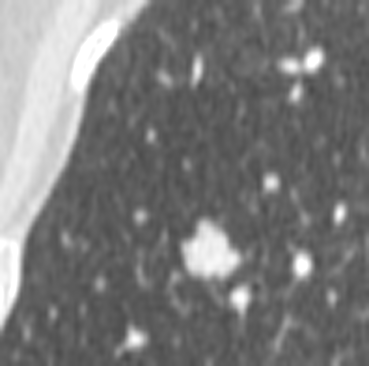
CT of the chest, sagittal reconstruction, magnified, lung window settings.
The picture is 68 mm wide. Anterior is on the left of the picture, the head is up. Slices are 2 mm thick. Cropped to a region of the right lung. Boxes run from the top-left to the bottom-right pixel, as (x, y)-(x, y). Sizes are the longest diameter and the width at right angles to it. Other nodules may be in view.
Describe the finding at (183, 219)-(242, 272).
Solid lung nodule in the right lung, about 1.2 x 1.0 cm.